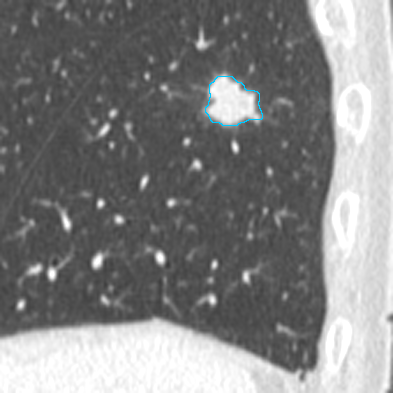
Chest CT, sagittal reformatted image, magnified, lung window settings.
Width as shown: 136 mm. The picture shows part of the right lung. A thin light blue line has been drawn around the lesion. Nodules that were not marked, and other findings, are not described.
FINDINGS: A solid nodule is seen in the right lung; it measures about 2.0 x 1.6 cm on this plane.